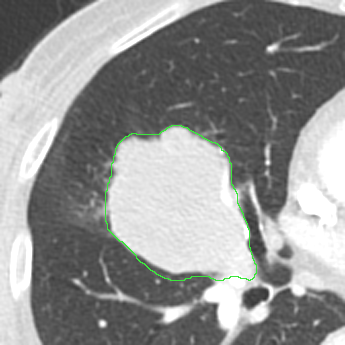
Thoracic CT, magnified axial slice, lung window (level -600, width 1600 HU).
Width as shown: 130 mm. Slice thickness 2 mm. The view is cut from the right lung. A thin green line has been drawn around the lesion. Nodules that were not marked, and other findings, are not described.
Description: A solid lung mass is seen in the right lung; it measures about 7.0 x 5.1 cm on this slice.
IMPRESSION: 7.0 cm solid lung mass in the right lung.